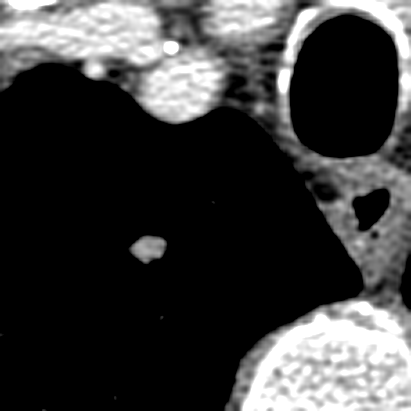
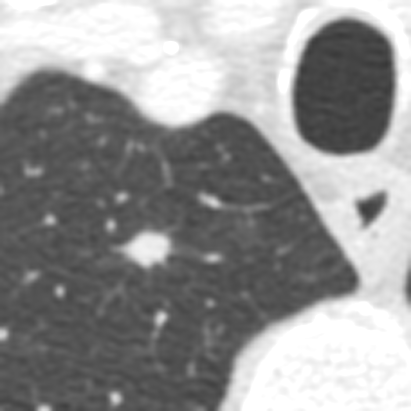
Thoracic CT, axial image, magnified, mediastinal window, then lung window.
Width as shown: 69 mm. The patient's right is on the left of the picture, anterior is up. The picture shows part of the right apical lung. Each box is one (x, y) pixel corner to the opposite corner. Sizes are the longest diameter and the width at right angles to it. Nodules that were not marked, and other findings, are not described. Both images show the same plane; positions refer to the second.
There is a solid nodule in the right apical zone, surrounded by aerated lung, measuring about 0.8 x 0.5 cm. It is of uniform soft-tissue density and hides the vessels within it. Location on the image: (126, 234) to (172, 266).